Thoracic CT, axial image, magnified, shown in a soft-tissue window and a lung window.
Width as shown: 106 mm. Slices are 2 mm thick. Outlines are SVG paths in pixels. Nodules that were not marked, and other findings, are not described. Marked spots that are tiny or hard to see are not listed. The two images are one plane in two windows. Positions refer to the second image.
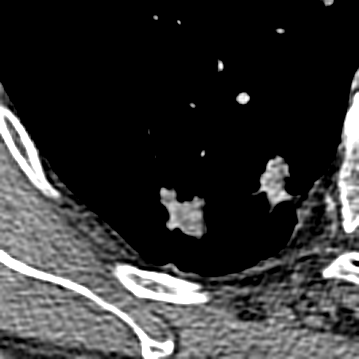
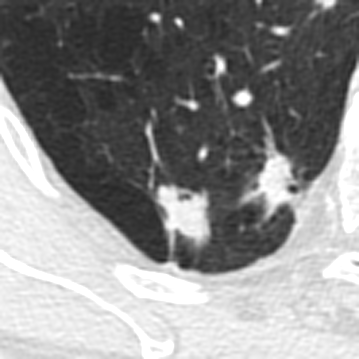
Findings: This slice shows at least two nodules. (1) 22 x 16 mm solid nodule, close to the pleura, outline M158 189L157 204L167 211L165 228L172 234H182L197 245L208 242L211 205L206 194L200 192L182 197L173 186Z. (2) Solid nodule, 24 x 12 mm, outline M272 139L270 149L259 166V192L265 203V220L296 197L288 187L293 181L292 164L275 147Z.
Conclusion: Multiple pulmonary nodules, up to 24 mm here.